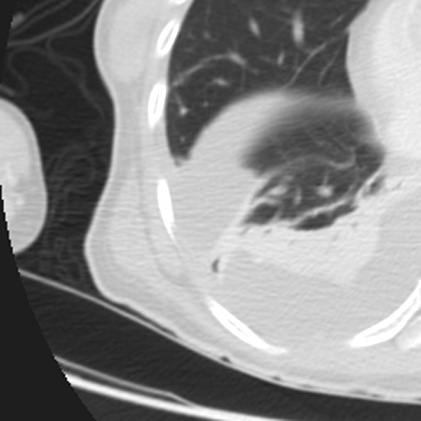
Chest CT, magnified axial image, lung window.
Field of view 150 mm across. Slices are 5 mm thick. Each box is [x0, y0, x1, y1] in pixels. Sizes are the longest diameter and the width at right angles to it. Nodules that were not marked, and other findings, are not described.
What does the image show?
A solid lesion is seen in the lung; it measures about 3.7 x 2.9 cm on this slice.
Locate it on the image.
Its bounding box is [174, 163, 253, 262].